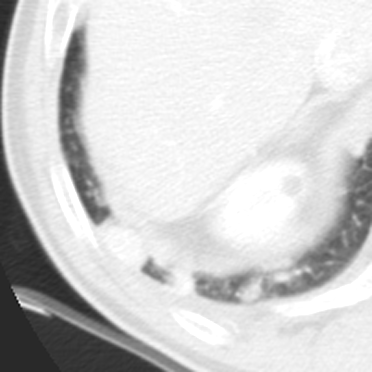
CT of the lungs, enlarged axial image, lung window.
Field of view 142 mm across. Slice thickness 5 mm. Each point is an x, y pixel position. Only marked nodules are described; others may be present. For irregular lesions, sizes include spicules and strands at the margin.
FINDINGS: At least three nodules are seen on this slice. (1) Solid nodule, 2.3 x 1.1 cm, at (121, 237). (2) Solid nodule, 1.8 x 1.0 cm, at (173, 276). (3) 2.2 x 0.8 cm irregular nodule or cluster of touching nodules, at (254, 290).
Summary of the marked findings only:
Multiple pulmonary nodules, up to 2.3 cm here.